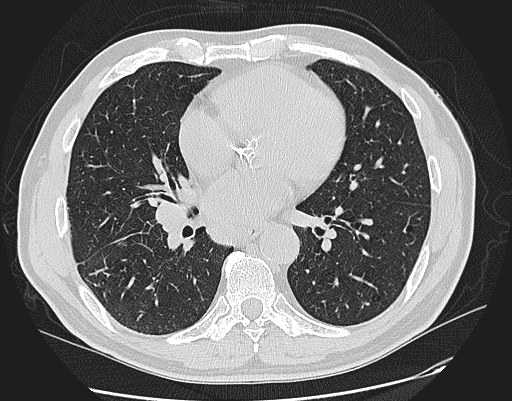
CT of the chest, axial image, lung window (level -450, width 1500 HU).
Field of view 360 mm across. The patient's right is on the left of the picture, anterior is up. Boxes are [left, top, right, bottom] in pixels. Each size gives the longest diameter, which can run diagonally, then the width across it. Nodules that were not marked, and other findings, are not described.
{"findings": "A solid mass is seen in the mid zone of the right lung, abutting the mediastinal or hilar structures; it measures about 27 by 19 mm on this slice.", "appearance": "It is dense throughout, with no ground-glass part.", "position": "[156, 203, 186, 236]."}